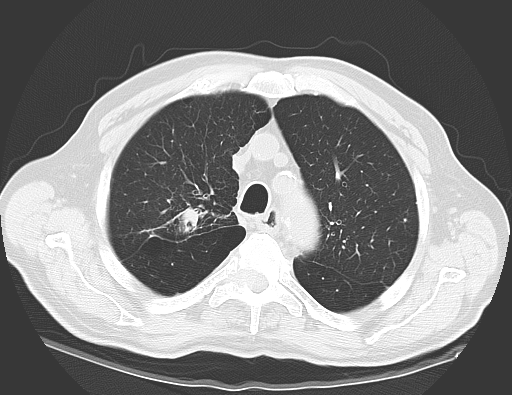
Thoracic CT, transverse slice, lung window settings.
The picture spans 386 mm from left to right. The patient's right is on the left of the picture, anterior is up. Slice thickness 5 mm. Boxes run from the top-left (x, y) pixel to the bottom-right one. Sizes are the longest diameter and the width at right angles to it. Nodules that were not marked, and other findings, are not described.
On this image: Solid mass in the upper zone of the right lung, about 21 x 15 mm. Its bounding box is (180, 208) to (198, 234).